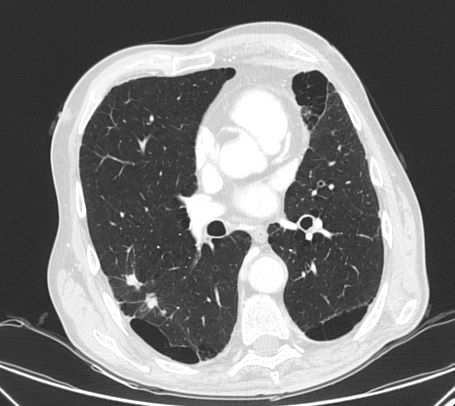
CT of the chest with intravenous contrast, axial image, lung window (level -550, width 1400 HU).
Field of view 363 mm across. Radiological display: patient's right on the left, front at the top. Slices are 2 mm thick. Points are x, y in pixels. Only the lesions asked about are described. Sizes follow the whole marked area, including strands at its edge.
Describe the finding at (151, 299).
Solid nodule in the right mid zone, posteriorly, about 14 x 10 mm. It is dense throughout, with no ground-glass part.
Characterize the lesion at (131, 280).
Cluster of touching nodules or irregular nodule in the mid zone of the right lung, posterior, about 17 x 11 mm.